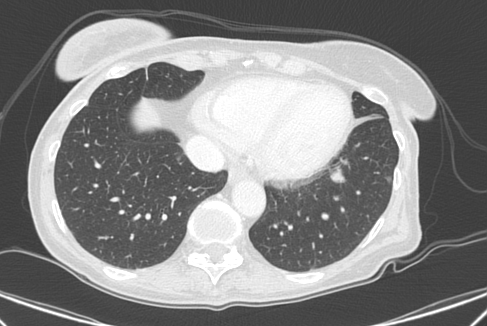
CT of the chest, contrast-enhanced, axial image at the level of the lower lung zones, lung window (level -600, width 1600 HU).
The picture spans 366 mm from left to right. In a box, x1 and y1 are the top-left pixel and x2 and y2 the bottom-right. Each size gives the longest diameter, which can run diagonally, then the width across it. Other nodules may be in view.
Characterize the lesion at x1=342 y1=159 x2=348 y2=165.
Solid nodule in the left lower zone, about 6 mm.
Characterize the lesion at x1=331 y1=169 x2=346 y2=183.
Solid nodule in the left lower lung, about 12 by 11 mm.